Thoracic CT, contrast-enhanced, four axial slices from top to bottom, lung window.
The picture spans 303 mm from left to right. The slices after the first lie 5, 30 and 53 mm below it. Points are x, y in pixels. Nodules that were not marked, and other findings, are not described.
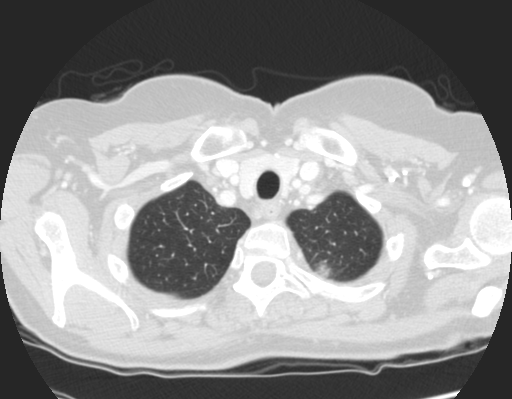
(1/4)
Solid mass in the left upper lung, posterior, about 12 by 10 mm. This slice passes near its upper edge. Location on the image: (322, 267).
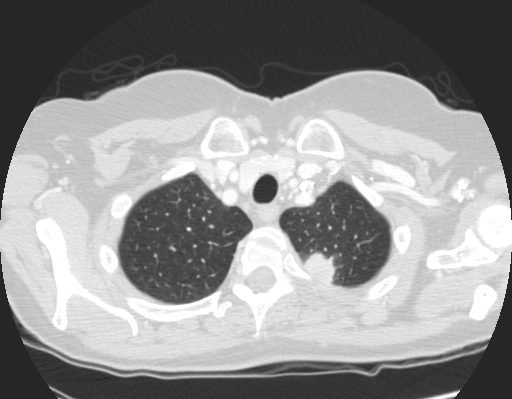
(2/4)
At this level it is about 22 by 16 mm. It is larger on the slices below. Location on the image: (323, 268).
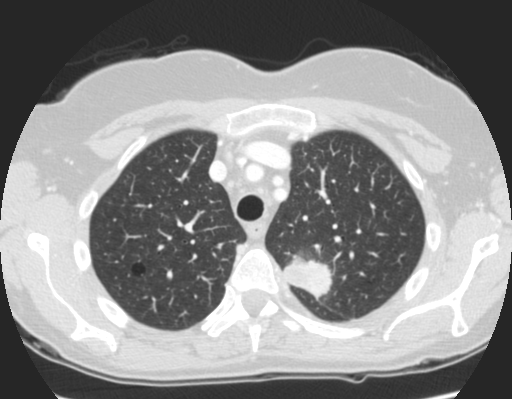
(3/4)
The mass measures about 30 by 23 mm here. It lies at (314, 277).
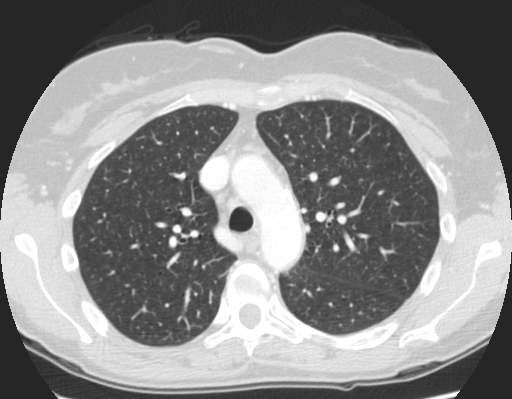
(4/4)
No nodule is marked on this slice.
Impression: Solid mass in the left upper zone, up to 30 mm on these images.